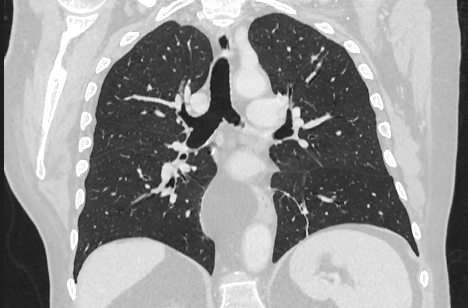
Thoracic CT, coronal reformat, lung window.
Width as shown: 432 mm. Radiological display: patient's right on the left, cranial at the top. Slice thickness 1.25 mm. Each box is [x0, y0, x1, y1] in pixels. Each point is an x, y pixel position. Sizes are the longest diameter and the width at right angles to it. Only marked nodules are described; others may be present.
{"findings": "There are two pulmonary nodules on this plane. (1) 6 mm solid nodule in the left upper lobe, within [312, 55, 318, 60]. (2) Nodule, 5 mm, in the left upper lobe, at (323, 48).", "impression": "Multiple pulmonary nodules in the left lung, up to 6 mm here."}